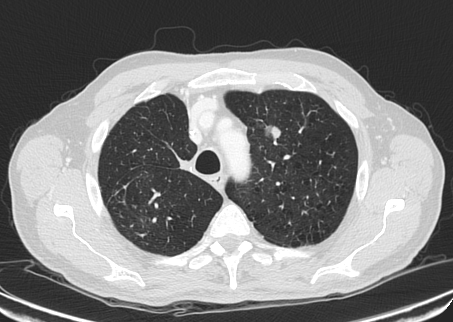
Thoracic CT with intravenous contrast, axial image, lung window (level -500, width 1500 HU).
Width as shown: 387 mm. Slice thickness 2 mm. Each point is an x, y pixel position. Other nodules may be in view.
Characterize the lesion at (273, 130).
Solid nodule in the left upper zone, anteriorly, about 14 by 10 mm.